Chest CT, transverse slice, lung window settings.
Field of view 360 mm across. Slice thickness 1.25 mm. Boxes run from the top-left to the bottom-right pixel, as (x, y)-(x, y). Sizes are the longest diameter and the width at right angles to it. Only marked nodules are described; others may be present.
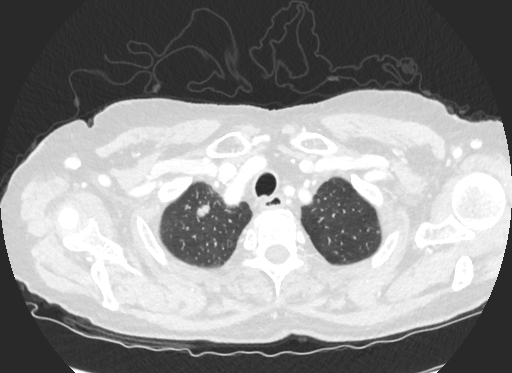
Description: There is a solid nodule in the right apical zone, measuring about 9 by 7 mm. It is larger on the slices below. Its bounding box is (198, 206)-(209, 216).